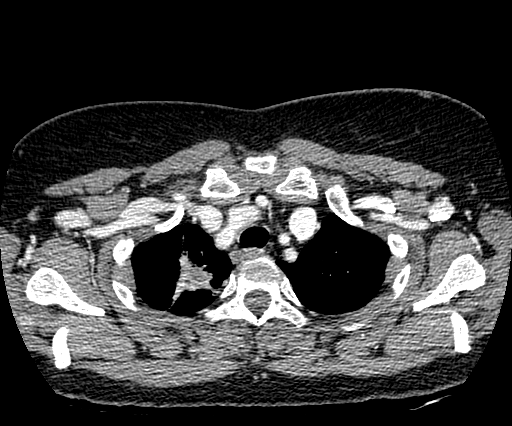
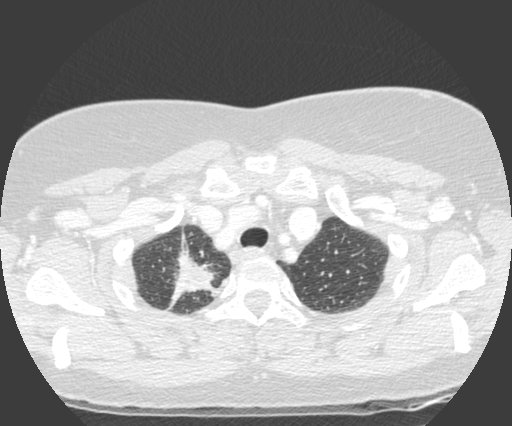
Thoracic CT with intravenous contrast, transverse slice, mediastinal window, then lung window.
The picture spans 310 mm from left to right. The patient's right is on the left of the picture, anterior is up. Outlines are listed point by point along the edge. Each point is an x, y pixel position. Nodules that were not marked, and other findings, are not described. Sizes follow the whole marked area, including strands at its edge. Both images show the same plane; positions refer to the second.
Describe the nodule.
There is an irregular solid mass in the right upper lobe, measuring about 34 by 26 mm.
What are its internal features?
It is of soft-tissue attenuation, about 80 HU.
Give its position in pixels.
Outline: 187,251 182,251 179,258 181,272 176,282 171,305 185,289 205,288 213,291 209,284 212,274 202,270 206,265 198,267 189,261.